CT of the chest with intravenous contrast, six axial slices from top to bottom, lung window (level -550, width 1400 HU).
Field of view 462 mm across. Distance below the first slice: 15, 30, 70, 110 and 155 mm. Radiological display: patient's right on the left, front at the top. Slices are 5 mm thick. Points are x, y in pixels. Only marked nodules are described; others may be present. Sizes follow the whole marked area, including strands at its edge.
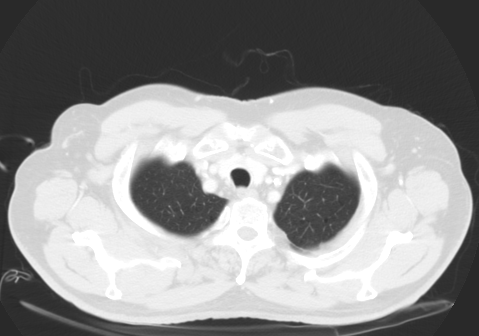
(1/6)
No nodule is marked on this slice.
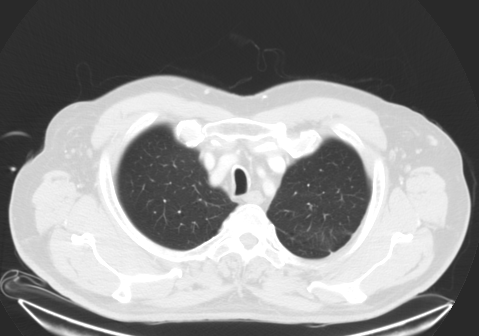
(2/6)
No nodule is marked on this slice.
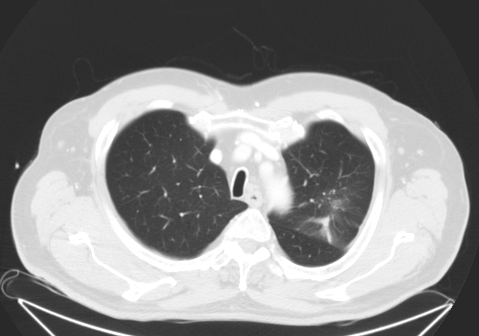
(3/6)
Solid mass in the left upper lobe, about 2.1 x 2.0 cm. Position: (324, 231).
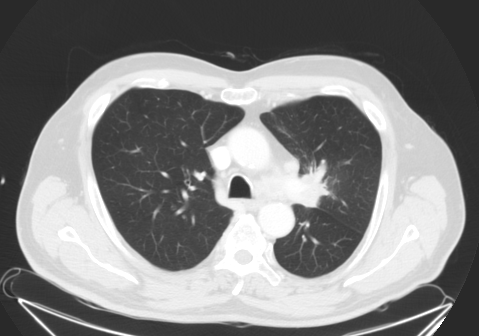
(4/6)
This slice shows a solid mass of about 5.0 x 3.5 cm in the left upper lobe, away from the chest wall. Location on the image: (309, 189).
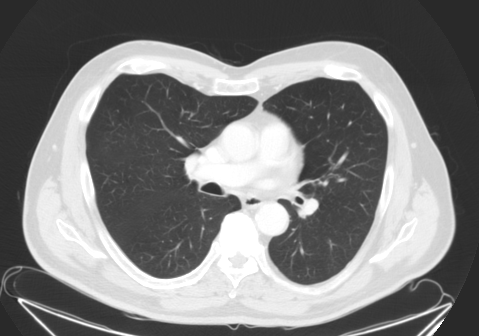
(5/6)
No nodule is marked on this slice.
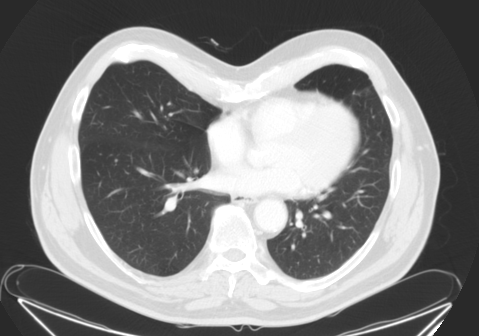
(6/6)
Pulmonary nodule in the right lower lung, away from the chest wall, about 0.5 x 0.4 cm. Position: (116, 160).
Conclusion: These slices show two lesions, one in each lung.